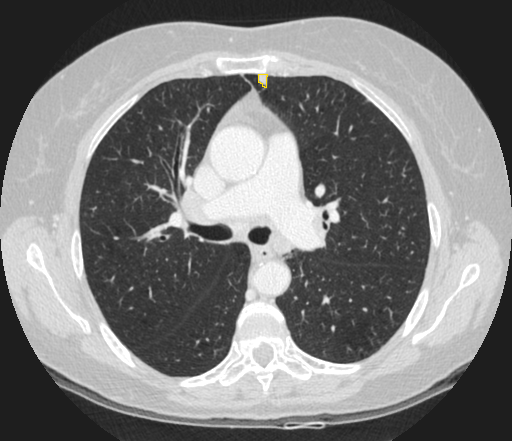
CT of the lungs, axial image, lung window.
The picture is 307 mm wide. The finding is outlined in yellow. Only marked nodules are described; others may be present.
There is a solid lesion in the lung, anterior, measuring about 8 by 6 mm. It is dense throughout, with no ground-glass part.